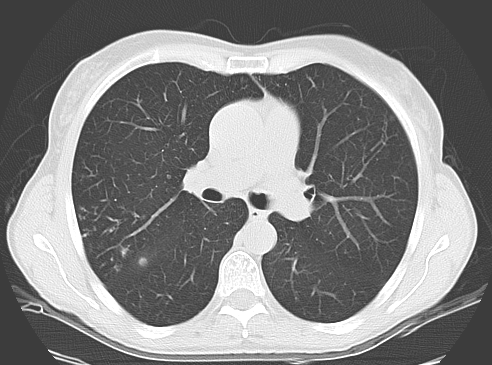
Chest CT, non-contrast, series of six axial images, cranial to caudal, lung window.
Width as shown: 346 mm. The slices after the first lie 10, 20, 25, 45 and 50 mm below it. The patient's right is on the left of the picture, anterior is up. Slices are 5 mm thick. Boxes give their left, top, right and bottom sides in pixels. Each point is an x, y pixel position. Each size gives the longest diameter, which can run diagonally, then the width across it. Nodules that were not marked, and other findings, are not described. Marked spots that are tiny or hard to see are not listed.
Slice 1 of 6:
This slice shows two pulmonary nodules. (1) Nodule, 0.8 x 0.4 cm, in the right mid lung, away from the chest wall, within left=122, top=247, right=129, bottom=256. (2) 0.7 x 0.6 cm solid nodule in the mid zone of the right lung, posteriorly, within left=139, top=258, right=148, bottom=265.
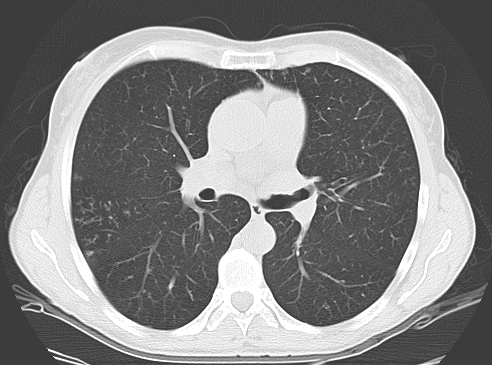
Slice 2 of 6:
There are three pulmonary nodules on this slice. (1) 0.6 x 0.4 cm nodule in the right mid zone, close to the pleura, within left=74, top=174, right=82, bottom=179. (2) 0.6 x 0.4 cm nodule in the right mid zone, abutting the pleura, within left=85, top=251, right=94, bottom=256. (3) Nodule, 0.5 x 0.3 cm, in the left mid zone, anteriorly, subpleural, at (309, 69).
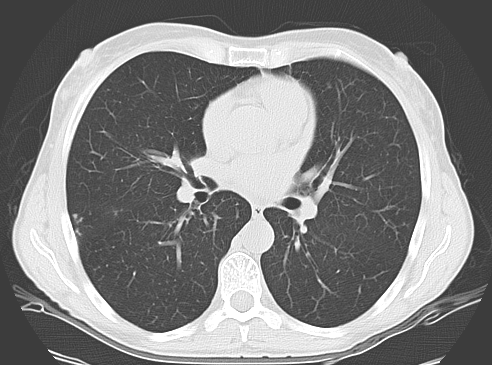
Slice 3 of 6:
This slice shows three pulmonary nodules. (1) Nodule, 0.4 x 0.4 cm, in the right mid zone, peripheral, at (75, 216). (2) 0.6 x 0.4 cm nodule in the right mid zone, abutting the pleura, within left=75, top=228, right=81, bottom=235. (3) 0.4 x 0.3 cm nodule in the mid zone of the right lung, close to the pleura, at (82, 219).
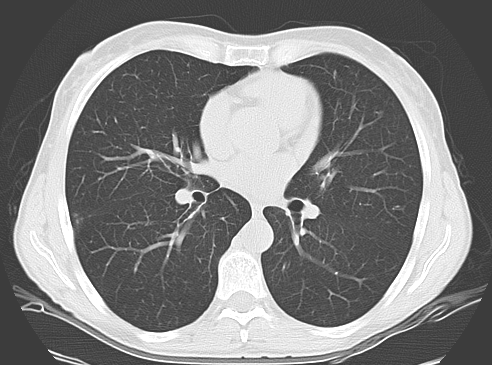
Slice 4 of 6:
Two nodules are seen on this slice. (1) Nodule, 0.4 x 0.4 cm, in the right mid lung, close to the pleura, at (74, 214). (2) Nodule, 0.4 x 0.3 cm, in the right mid lung, peripheral, at (77, 221).
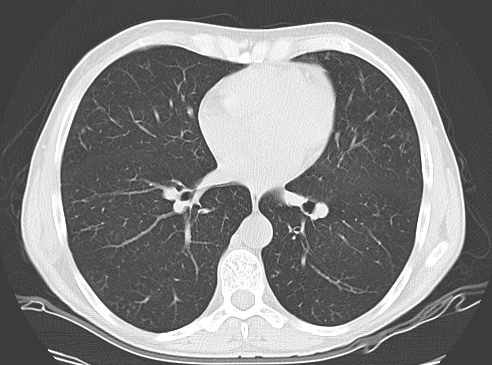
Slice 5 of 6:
At least three nodules are seen on this slice. (1) 0.6 x 0.4 cm nodule in the right lung, subpleural, at (83, 131). (2) 0.3 x 0.3 cm nodule in the right lung, posterior, close to the pleura, at (128, 311). (3) Nodule, 0.6 x 0.4 cm, in the left lung, anterior, abutting the pleura, at (328, 57).
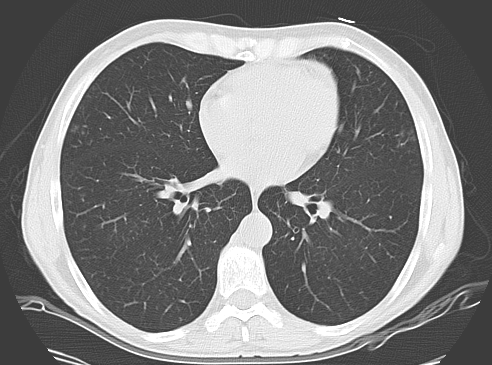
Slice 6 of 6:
At least two nodules are seen on this slice. (1) Nodule, 0.7 x 0.3 cm, in the lower zone of the right lung, subpleural, within left=71, top=125, right=78, bottom=133. (2) Nodule, 0.5 x 0.3 cm, in the left lung, peripheral, at (401, 133).
Impression: These slices show multiple nodules in both lungs.